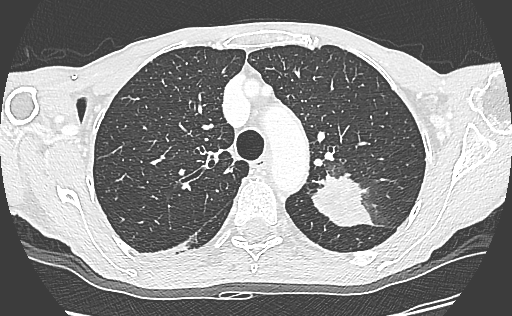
Thoracic CT with intravenous contrast, series of four axial images, cranial to caudal, lung window settings.
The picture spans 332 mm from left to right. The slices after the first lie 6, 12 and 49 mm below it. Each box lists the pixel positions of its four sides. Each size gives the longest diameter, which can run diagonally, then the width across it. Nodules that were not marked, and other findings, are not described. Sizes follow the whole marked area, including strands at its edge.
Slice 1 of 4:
Solid mass in the left upper lung, posterior, about 47 x 33 mm. Its bounding box is left=311, top=173, right=374, bottom=227.
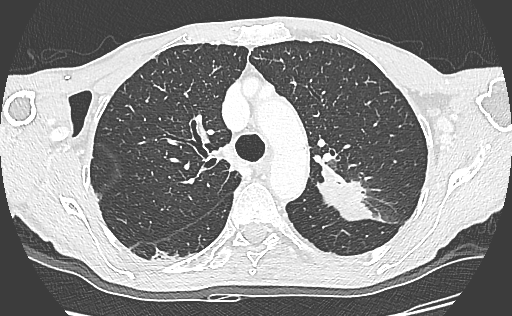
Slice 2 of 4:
It measures about 54 x 27 mm on this slice. Its bounding box is left=316, top=164, right=384, bottom=222.
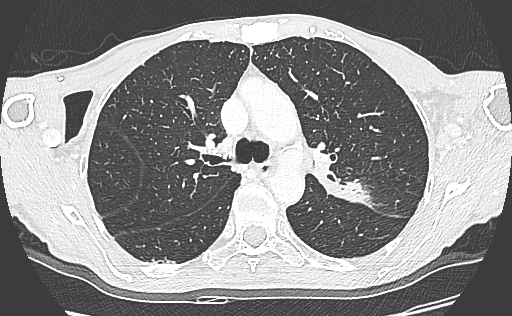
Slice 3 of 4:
About 35 x 17 mm here. It is larger on the slices above. It lies within left=324, top=179, right=374, bottom=208.
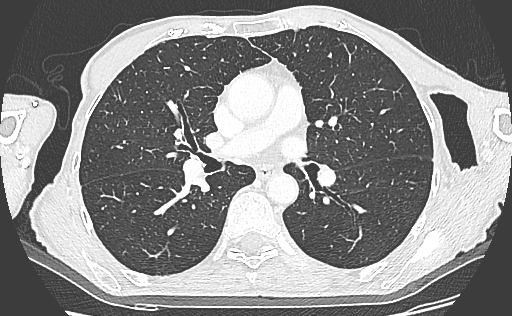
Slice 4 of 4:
No nodule is marked on this slice.
Impression: Solid mass in the left upper lung, up to 54 mm on these images.